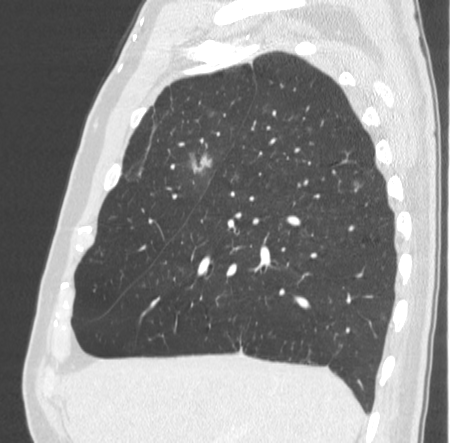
Chest CT with intravenous contrast, sagittal reformat, lung window settings.
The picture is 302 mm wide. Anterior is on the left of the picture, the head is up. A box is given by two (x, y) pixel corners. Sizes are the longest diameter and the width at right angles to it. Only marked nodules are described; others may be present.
On this image: Subsolid nodule in the lung, about 18 x 16 mm. Location on the image: (189, 153)-(212, 172).